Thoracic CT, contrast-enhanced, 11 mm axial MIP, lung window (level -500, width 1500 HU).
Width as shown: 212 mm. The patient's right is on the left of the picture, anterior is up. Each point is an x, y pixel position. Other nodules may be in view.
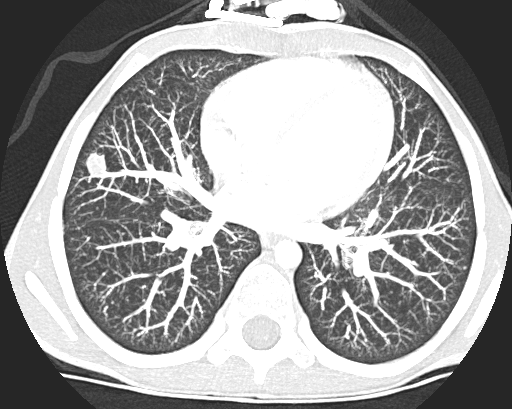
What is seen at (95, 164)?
Solid nodule in the right lung, about 1.2 x 0.9 cm.